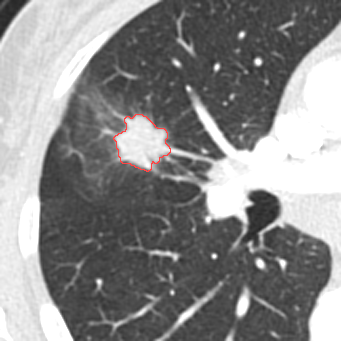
Chest CT, transverse slice, magnified, lung window.
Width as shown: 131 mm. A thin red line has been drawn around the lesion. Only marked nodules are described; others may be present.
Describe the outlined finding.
Solid mass in the lung, about 2.1 x 1.9 cm.